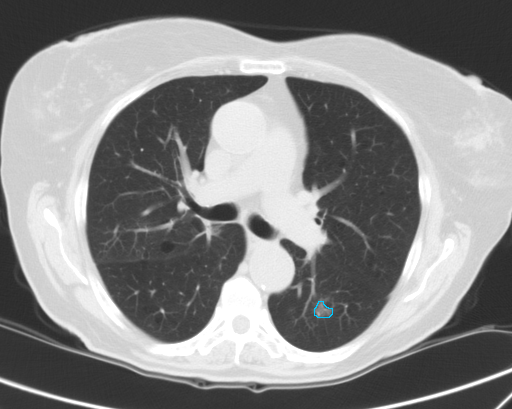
Thoracic CT, non-contrast, axial slice, lung window settings.
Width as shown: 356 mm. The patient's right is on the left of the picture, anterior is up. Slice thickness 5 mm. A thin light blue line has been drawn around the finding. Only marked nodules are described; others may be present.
A lung nodule is seen in the left lung, posterior, away from the chest wall; it measures about 1.2 x 1.2 cm on this slice.